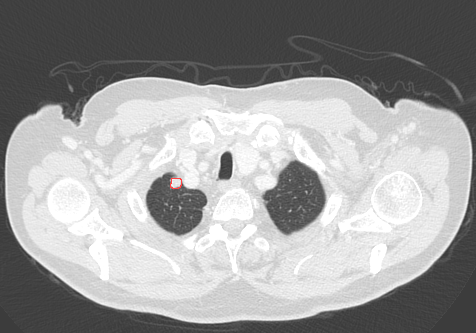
CT of the chest with intravenous contrast, axial image, lung window.
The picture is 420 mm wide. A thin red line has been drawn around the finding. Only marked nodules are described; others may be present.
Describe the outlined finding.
This slice shows a solid nodule of about 0.9 x 0.8 cm in the right apical lung, against the mediastinum or hilum.
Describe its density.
It is of uniform soft-tissue density and hides the vessels within it.